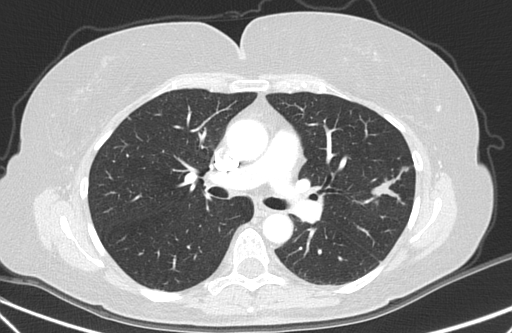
CT of the lungs with intravenous contrast, transverse slice, lung window (level -550, width 1400 HU).
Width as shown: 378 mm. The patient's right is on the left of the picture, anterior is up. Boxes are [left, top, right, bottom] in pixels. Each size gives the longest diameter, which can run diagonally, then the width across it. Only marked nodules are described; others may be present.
Description: There is a solid pulmonary nodule in the left mid lung, measuring about 16 x 7 mm. Position: [374, 181, 391, 195].